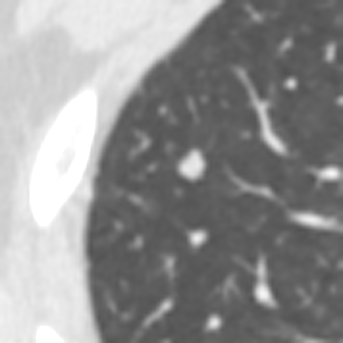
CT of the lungs, enlarged axial image, lung window (level -600, width 1600 HU).
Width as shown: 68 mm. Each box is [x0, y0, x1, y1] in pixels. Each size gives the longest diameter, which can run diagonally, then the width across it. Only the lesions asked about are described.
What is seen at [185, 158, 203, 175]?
Nodule in the lung, away from the chest wall, about 4 mm.